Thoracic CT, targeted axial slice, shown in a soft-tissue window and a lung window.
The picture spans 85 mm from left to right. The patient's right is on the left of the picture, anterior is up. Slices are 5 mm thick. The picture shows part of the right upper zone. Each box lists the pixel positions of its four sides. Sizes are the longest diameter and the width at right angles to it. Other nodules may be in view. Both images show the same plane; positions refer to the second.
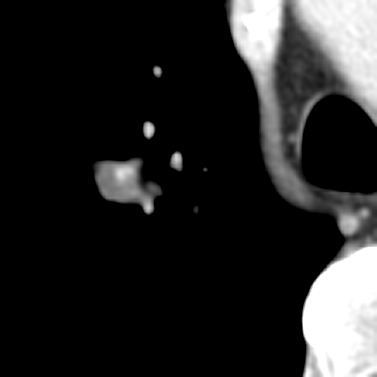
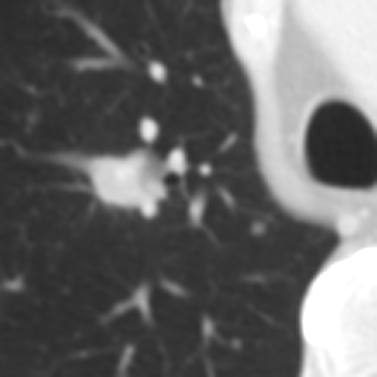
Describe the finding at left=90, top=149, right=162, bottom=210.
Solid nodule in the right upper zone, surrounded by aerated lung, about 18 by 15 mm.